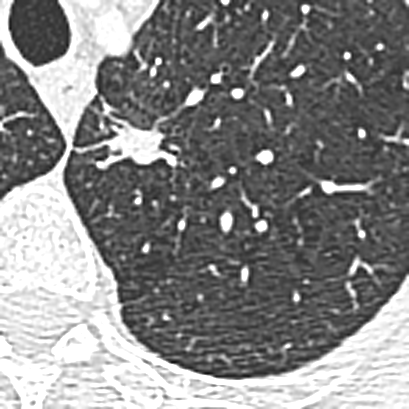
CT of the chest, axial slice, magnified, lung window.
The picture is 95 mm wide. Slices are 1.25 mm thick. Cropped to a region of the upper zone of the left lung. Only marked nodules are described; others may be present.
Solid nodule in the upper zone of the left lung, about 12 x 9 mm.